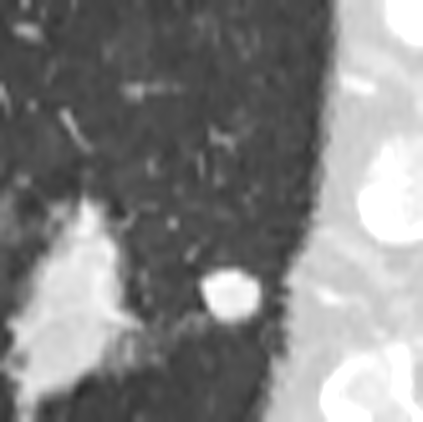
Thoracic CT, sagittal reconstruction, magnified, lung window.
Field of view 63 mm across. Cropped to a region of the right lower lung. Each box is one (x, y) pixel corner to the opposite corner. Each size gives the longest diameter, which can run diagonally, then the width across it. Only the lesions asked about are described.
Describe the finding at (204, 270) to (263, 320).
Rounded solid lung nodule in the right lower zone, about 1.0 x 0.8 cm. It is of uniform soft-tissue density and hides the vessels within it.